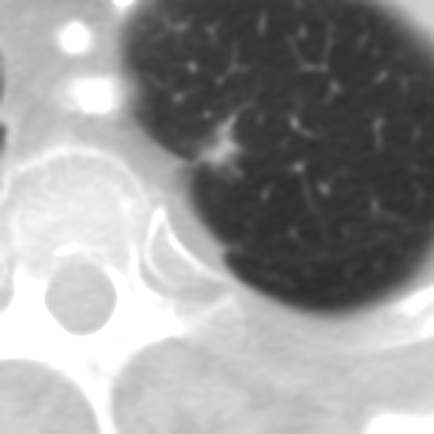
Thoracic CT, enlarged transverse slice, lung window settings.
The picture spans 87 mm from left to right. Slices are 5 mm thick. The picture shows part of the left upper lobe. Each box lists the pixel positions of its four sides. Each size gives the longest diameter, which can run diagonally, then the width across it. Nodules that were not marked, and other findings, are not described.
{"findings": "There is a nodule in the left upper lobe, surrounded by aerated lung, measuring about 10 by 6 mm.", "position": "left=203, top=123, right=240, bottom=169.", "impression": "Left upper lobe: nodule, 10 mm."}